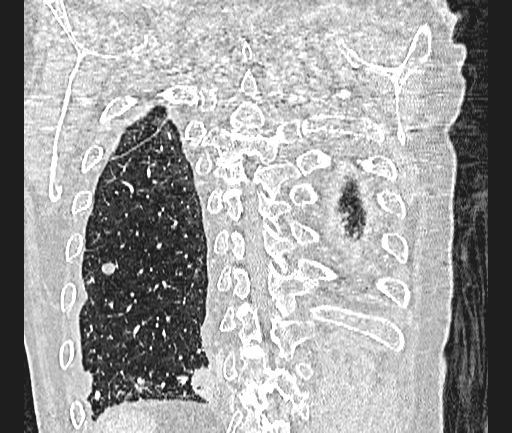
Chest CT, coronal reformat, lung window.
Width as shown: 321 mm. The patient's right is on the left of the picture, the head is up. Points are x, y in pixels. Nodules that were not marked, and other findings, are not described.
There is a rounded solid nodule in the right lung, measuring about 9 mm. It is dense throughout, with no ground-glass part. It lies at (109, 268).